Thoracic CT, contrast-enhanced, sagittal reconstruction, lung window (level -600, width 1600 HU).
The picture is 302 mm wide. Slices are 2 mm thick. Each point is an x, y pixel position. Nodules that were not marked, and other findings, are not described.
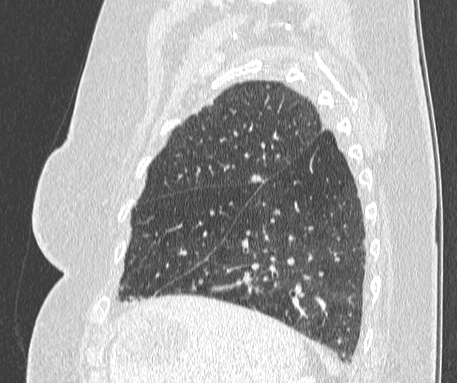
{"findings": "There is a solid nodule in the mid lung, measuring about 0.7 x 0.6 cm.", "position": "It lies at (256, 177).", "impression": "0.7 cm solid nodule in the mid lung."}